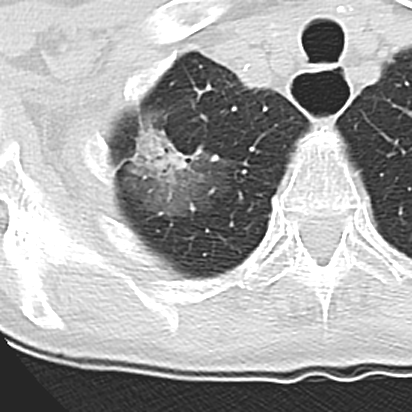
Chest CT, five enlarged axial slices from top to bottom, lung window (level -500, width 1500 HU).
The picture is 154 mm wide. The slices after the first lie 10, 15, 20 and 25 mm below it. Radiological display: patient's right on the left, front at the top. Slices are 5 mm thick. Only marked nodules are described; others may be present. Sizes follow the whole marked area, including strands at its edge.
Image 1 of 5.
An irregularly shaped mass is seen in the lung; it measures about 44 by 36 mm on this slice.
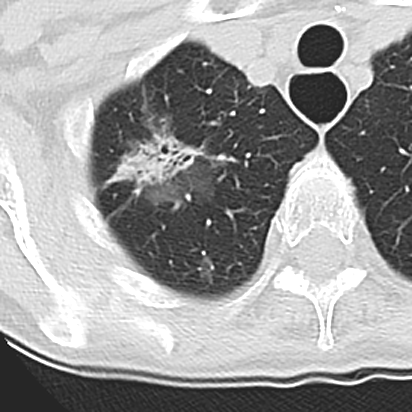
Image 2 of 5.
This slice shows a mass of about 42 by 26 mm in the lung.
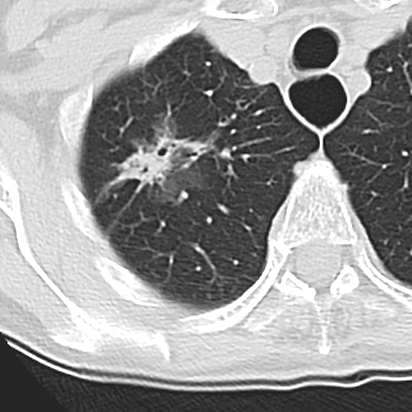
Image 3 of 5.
There is a mass in the lung, measuring about 48 by 23 mm.
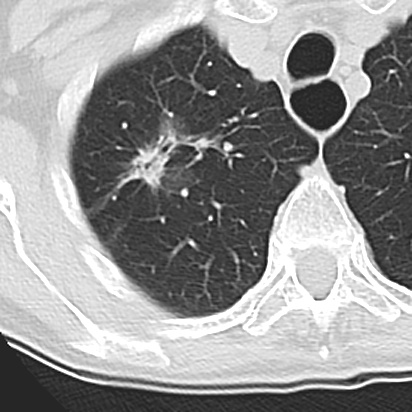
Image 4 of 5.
Mass in the lung, about 34 by 17 mm.
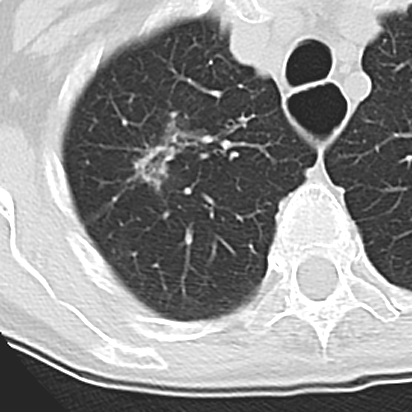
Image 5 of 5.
Mass in the lung, about 35 by 20 mm.
Impression: Mass in the lung, up to 48 mm on these images.